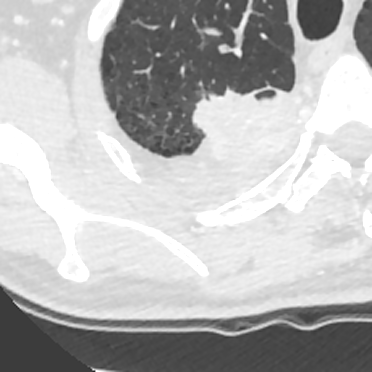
Thoracic CT, series of seven enlarged axial images, cranial to caudal, lung window settings.
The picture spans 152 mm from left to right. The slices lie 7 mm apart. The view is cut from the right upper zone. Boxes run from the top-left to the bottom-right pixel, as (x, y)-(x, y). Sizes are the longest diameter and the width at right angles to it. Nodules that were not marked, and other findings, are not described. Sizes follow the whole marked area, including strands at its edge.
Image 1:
A solid mass is seen in the right upper lung; it measures about 47 by 29 mm on this slice. Location on the image: (192, 92)-(292, 164).
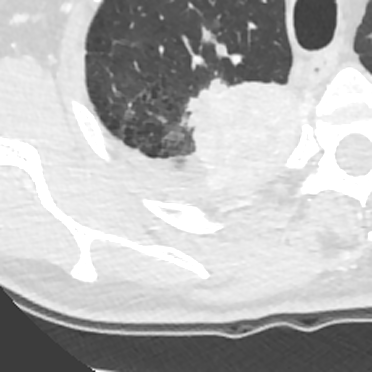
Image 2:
A solid mass is seen in the right upper lung; it measures about 49 by 43 mm on this slice. Its bounding box is (191, 81)-(293, 191).
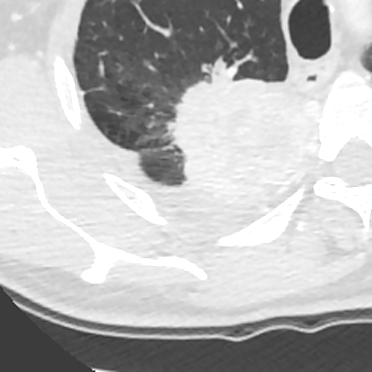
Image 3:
A solid mass is seen in the right upper lung; it measures about 56 by 55 mm on this slice. It lies within (175, 78)-(303, 200).
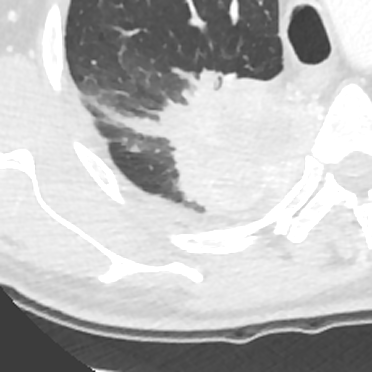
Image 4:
A solid mass is seen in the upper zone of the right lung; it measures about 69 by 58 mm on this slice. It is of uniform soft-tissue density and hides the vessels within it. It lies within (126, 73)-(292, 212).
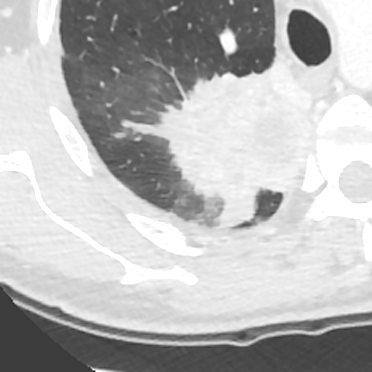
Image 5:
This slice shows a solid mass of about 74 by 62 mm in the right upper lung. Location on the image: (126, 74)-(306, 225).
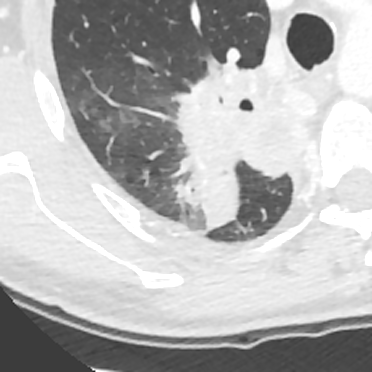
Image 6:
Group of merging nodules or irregular mass in the right upper zone, about 68 by 55 mm. Position: (176, 68)-(297, 230).
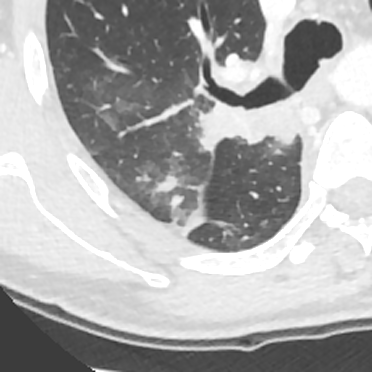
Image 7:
Group of merging nodules or irregular mass in the right upper lung, about 40 by 23 mm. Position: (201, 102)-(297, 148).
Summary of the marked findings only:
Solid mass in the upper zone of the right lung, up to 74 mm on these images.